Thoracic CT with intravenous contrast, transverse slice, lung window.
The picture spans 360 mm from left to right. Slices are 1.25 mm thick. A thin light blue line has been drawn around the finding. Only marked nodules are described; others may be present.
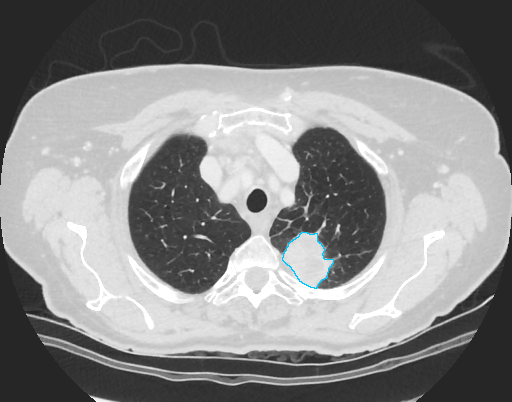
FINDINGS: Solid mass in the left upper lung, posterior, about 39 by 34 mm.